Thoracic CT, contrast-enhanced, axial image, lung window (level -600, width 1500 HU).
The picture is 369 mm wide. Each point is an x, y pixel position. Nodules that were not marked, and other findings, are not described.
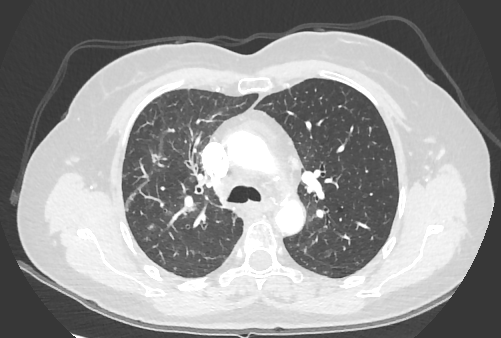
Description: There is a nodule in the right upper zone, posteriorly, measuring about 0.3 x 0.2 cm. It is larger on the slices above. Location on the image: (151, 227).